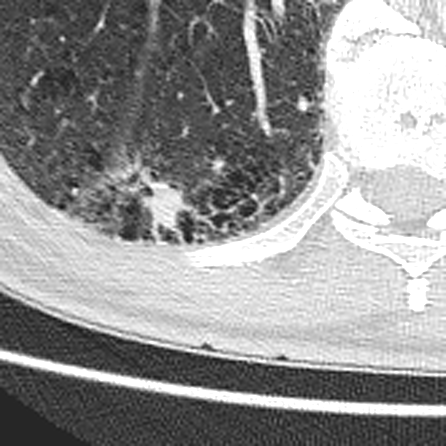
CT of the chest, enlarged axial image, lung window (level -500, width 1500 HU).
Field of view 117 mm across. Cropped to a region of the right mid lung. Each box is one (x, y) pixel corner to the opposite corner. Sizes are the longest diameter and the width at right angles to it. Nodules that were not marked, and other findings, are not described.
Findings: Solid nodule in the right mid zone, about 1.3 x 1.1 cm. Location on the image: (142, 185) to (190, 229).